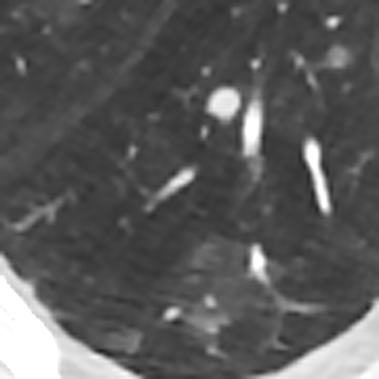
CT of the chest, magnified transverse slice, lung window.
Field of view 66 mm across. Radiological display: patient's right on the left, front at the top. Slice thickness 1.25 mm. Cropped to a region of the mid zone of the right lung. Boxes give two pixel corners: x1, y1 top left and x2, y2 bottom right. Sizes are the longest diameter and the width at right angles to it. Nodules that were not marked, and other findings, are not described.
FINDINGS: This slice shows two pulmonary nodules. (1) 0.6 x 0.5 cm solid lung nodule in the mid zone of the right lung, away from the chest wall, within x1=207 y1=88 x2=243 y2=117. (2) 0.4 x 0.4 cm lung nodule in the right lung, away from the chest wall, within x1=326 y1=46 x2=348 y2=70.
Impression: Two pulmonary nodules, the largest 0.6 cm on this slice.